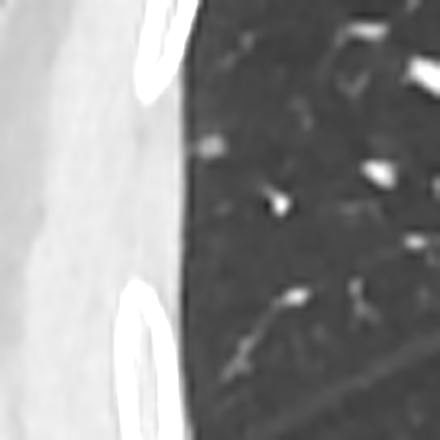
Thoracic CT, axial image, magnified, lung window.
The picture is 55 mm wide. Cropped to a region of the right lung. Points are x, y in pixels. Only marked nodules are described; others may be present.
{"findings": "Pulmonary nodule in the right lung, about 3 mm.", "position": "(219, 148)."}